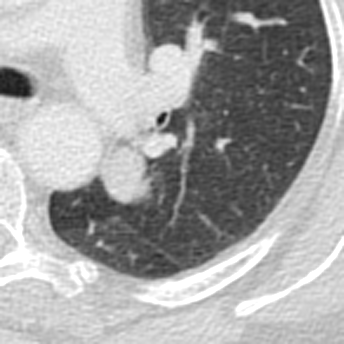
Thoracic CT, enlarged axial slice, lung window settings.
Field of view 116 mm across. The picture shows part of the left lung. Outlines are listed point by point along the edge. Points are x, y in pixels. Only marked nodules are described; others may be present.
- Findings: Solid nodule in the left lung, about 21 by 18 mm.
- Position: Its edge follows (124, 146) (108, 157) (101, 171) (101, 179) (114, 199) (123, 204) (142, 204) (152, 196) (152, 178) (147, 173) (150, 164) (147, 157) (136, 149).